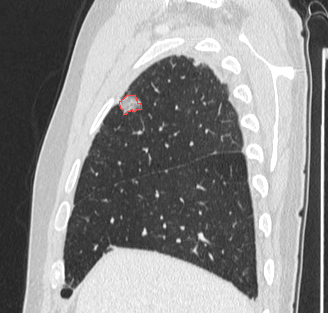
Chest CT with intravenous contrast, sagittal reformat, lung window (level -500, width 1500 HU).
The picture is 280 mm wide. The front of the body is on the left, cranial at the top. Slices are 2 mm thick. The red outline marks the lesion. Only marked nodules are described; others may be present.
This plane shows a nodule of about 18 by 17 mm in the upper zone, anterior.